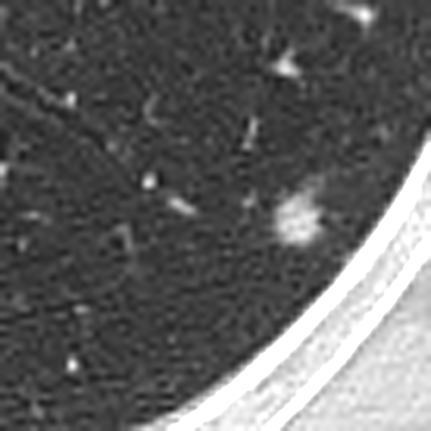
CT of the lungs, series of three enlarged axial images, cranial to caudal, lung window.
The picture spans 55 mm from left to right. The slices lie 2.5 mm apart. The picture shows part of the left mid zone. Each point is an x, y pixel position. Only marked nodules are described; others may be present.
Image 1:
Solid pulmonary nodule in the left mid zone, about 9 mm. Position: (304, 223).
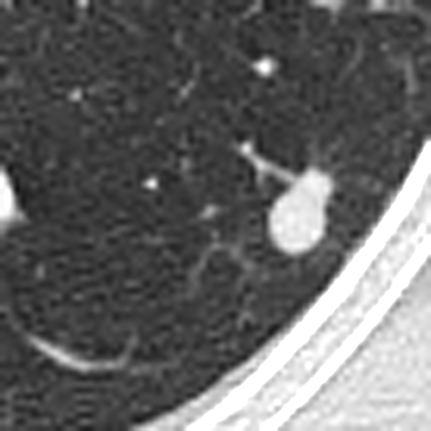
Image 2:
A solid pulmonary nodule is seen in the mid zone of the left lung, peripheral; it measures about 10 x 8 mm on this slice.
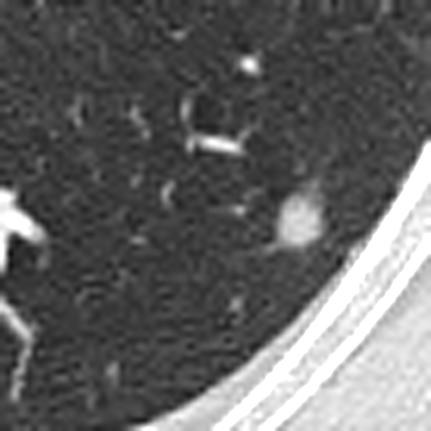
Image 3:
Solid pulmonary nodule in the left mid zone, about 8 mm. Location on the image: (302, 223).
IMPRESSION: Solid pulmonary nodule in the left mid lung. It measures 10 x 8 mm on its widest slice and 6 mm from top to bottom, volume about 330 mm³.